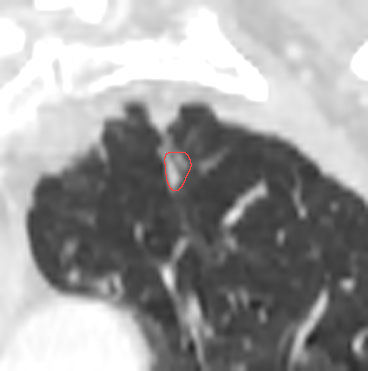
CT of the chest, enlarged coronal reformatted image, lung window.
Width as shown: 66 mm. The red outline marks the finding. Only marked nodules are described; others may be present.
On this image: This plane shows a subsolid nodule of about 6 by 4 mm in the lung.